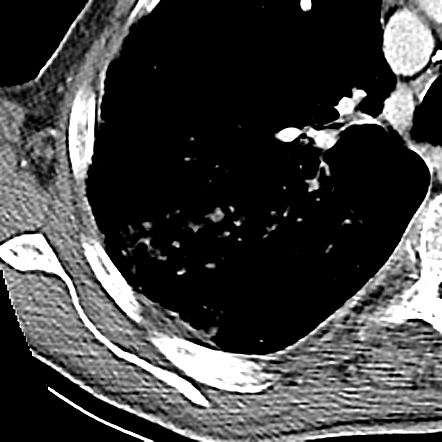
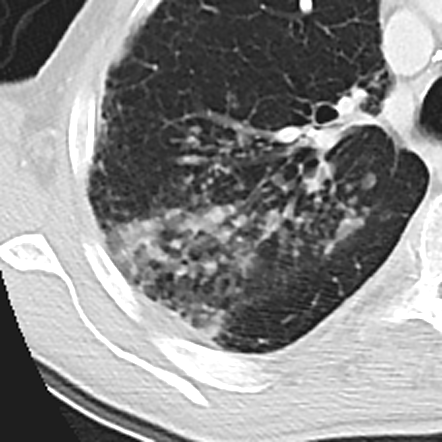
Thoracic CT, magnified axial slice, shown in a soft-tissue window and a lung window.
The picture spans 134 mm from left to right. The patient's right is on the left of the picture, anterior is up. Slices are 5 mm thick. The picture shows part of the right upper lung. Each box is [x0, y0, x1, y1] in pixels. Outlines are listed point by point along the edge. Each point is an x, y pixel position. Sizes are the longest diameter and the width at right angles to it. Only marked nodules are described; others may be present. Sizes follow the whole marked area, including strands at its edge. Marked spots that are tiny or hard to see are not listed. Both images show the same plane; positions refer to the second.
On this image: At least three lesions are seen on this slice. (1) Irregular mass or group of merging nodules, 6.2 x 4.6 cm, in the right upper zone, in contact with the chest wall pleura, outline 99,230 143,294 214,342 226,310 161,299 158,286 246,278 275,239 279,259 303,249 275,205 256,244 240,235 256,215 211,200 211,188. (2) Nodule, 0.4 x 0.3 cm, in the right lung, away from the chest wall, within [191, 126, 201, 135]. (3) Nodule, 1.2 x 1.0 cm, in the right lung, surrounded by aerated lung, outline 268,170 259,184 267,185 277,193 277,197 286,199 296,178 287,179 278,169.
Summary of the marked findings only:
Multiple pulmonary lesions, up to 6.2 cm here.